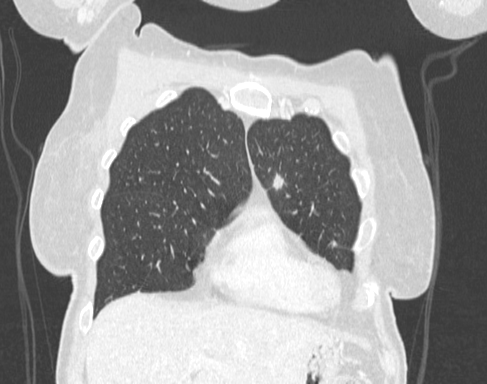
Chest CT, contrast-enhanced, coronal reconstruction, lung window.
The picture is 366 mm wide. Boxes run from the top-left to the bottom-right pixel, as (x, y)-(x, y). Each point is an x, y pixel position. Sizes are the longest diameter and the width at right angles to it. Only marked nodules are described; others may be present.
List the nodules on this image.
This plane shows three pulmonary nodules. (1) 4 mm nodule in the right lung, at (153, 130). (2) 12 x 10 mm solid nodule in the left mid zone, within (272, 174)-(284, 189). (3) Nodule, 6 mm, in the left lower zone, within (331, 240)-(337, 247).